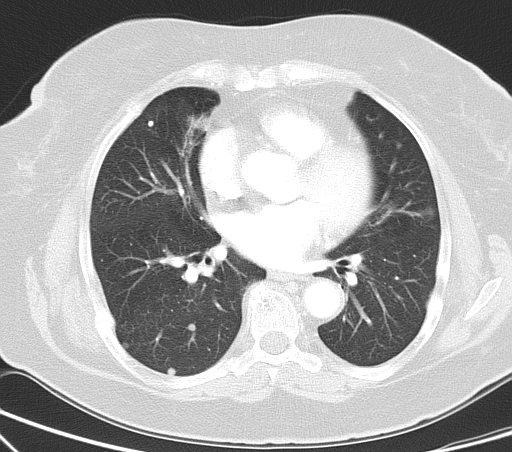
Chest CT, contrast-enhanced, axial image, lung window (level -550, width 1400 HU).
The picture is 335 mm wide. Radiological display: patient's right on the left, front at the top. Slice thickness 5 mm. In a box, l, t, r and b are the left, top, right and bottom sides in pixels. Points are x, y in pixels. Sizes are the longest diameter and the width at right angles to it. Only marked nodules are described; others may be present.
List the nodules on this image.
There are four pulmonary nodules on this slice. (1) 6 by 4 mm nodule in the right lung, posteriorly, abutting the pleura, within l=122, t=343, r=128, b=349. (2) 5 mm nodule in the right lung, anterior, peripheral, at (150, 122). (3) Nodule, 5 mm, in the right lung, posteriorly, against the costal pleura, within l=167, t=368, r=175, b=373. (4) Nodule, 6 mm, in the right lung, posterior, away from the chest wall, within l=188, t=323, r=195, b=330.